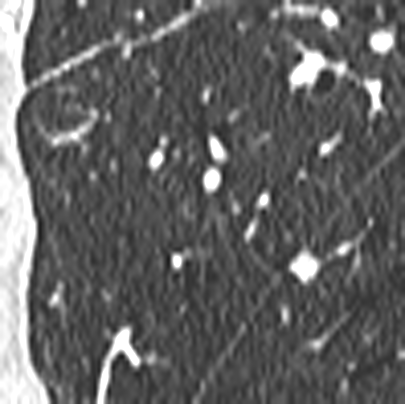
CT of the lungs, targeted sagittal reconstruction, lung window.
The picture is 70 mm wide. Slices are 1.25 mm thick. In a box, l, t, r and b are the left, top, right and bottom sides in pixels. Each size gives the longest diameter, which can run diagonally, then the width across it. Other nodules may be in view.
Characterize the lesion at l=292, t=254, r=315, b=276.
Nodule, about 0.4 x 0.4 cm.